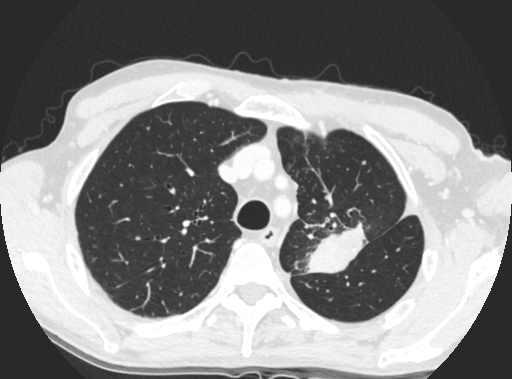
CT of the lungs, transverse slice, lung window.
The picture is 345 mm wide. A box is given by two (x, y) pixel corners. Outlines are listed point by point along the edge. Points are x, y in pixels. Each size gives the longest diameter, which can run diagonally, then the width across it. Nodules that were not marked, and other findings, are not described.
Description: Four lesions are seen on this slice. (1) 0.5 x 0.4 cm lung nodule in the upper zone of the right lung, away from the chest wall, within (134, 236)-(141, 241). (2) Lung nodule, 0.2 x 0.2 cm, in the right upper lung, anterior, subpleural, at (148, 129). (3) 5.0 x 2.4 cm solid lung mass in the left upper lobe, outline (360, 223) (352, 230) (347, 230) (340, 234) (334, 234) (321, 242) (311, 254) (307, 263) (306, 272) (341, 272) (363, 249) (362, 240) (365, 238) (361, 232). (4) Lung nodule, 0.4 x 0.4 cm, in the left upper lung, anterior, at (364, 163).
Conclusion: Multiple pulmonary lesions in both lungs, up to 5.0 cm here.